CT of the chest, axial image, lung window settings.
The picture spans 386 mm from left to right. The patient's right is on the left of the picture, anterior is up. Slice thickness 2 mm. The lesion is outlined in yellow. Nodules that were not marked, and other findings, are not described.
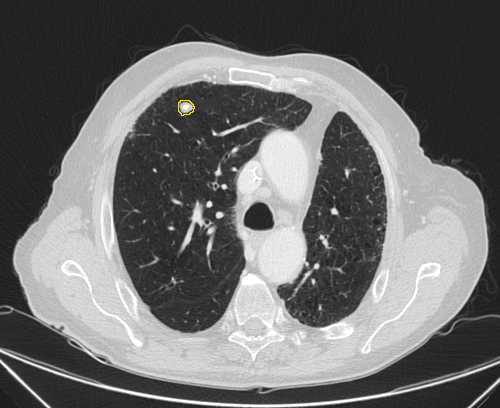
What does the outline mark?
Round nodule in the right upper lobe, anterior, about 1.2 x 1.1 cm.